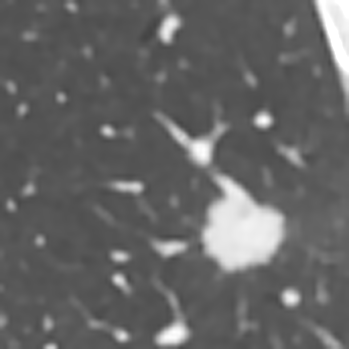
CT of the lungs, targeted transverse slice, lung window.
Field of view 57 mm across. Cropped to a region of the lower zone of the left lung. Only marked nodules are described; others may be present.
This slice shows a solid nodule of about 13 x 11 mm in the left lower zone.